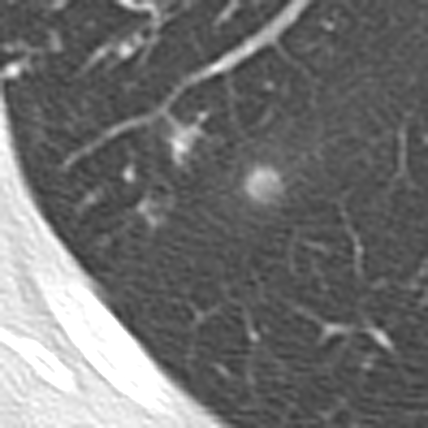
Chest CT, enlarged axial slice, lung window settings.
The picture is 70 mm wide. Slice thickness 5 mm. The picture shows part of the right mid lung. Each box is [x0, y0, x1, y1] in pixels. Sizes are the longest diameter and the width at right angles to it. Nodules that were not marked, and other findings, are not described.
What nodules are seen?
Two nodules are seen on this slice. (1) Nodule, 0.8 x 0.4 cm, in the right lung, surrounded by aerated lung, within [173, 121, 206, 163]. (2) Solid nodule, 0.7 x 0.6 cm, in the right mid zone, within [246, 169, 288, 202].